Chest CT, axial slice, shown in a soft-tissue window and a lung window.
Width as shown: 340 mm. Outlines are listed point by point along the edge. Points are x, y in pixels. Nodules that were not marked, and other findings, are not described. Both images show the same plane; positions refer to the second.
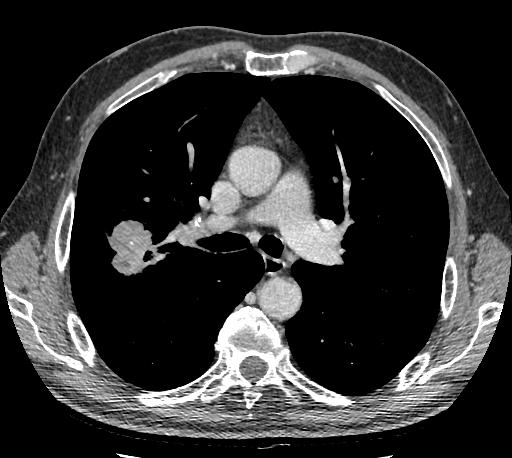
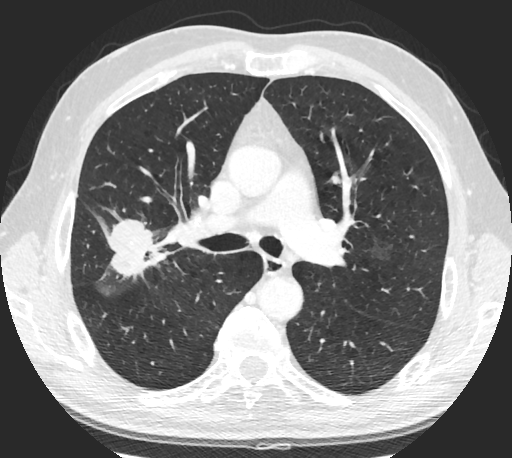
An irregular solid mass is seen in the mid zone of the right lung; it measures about 43 by 37 mm on this slice. Its edge follows (132, 220) (122, 221) (114, 226) (110, 237) (107, 235) (117, 252) (111, 263) (125, 275) (141, 272) (169, 253) (158, 253) (151, 243) (151, 233).